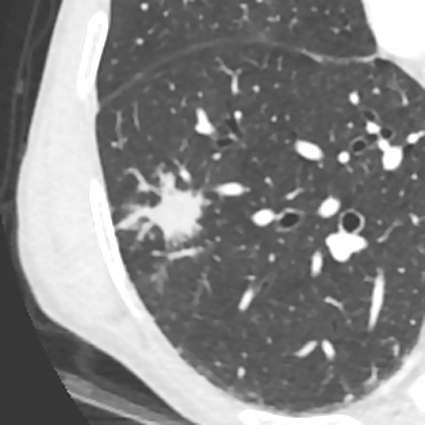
Chest CT, magnified axial image, lung window.
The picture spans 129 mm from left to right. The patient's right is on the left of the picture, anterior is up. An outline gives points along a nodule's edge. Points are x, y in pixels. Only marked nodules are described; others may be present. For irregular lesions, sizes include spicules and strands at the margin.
There is an irregular nodule or cluster of touching nodules in the lung, measuring about 2.6 x 1.9 cm. Its edge follows 200,198 174,191 171,177 167,176 163,179 163,203 155,209 140,209 121,225 124,227 145,213 163,227 167,236 174,231 188,233 198,215.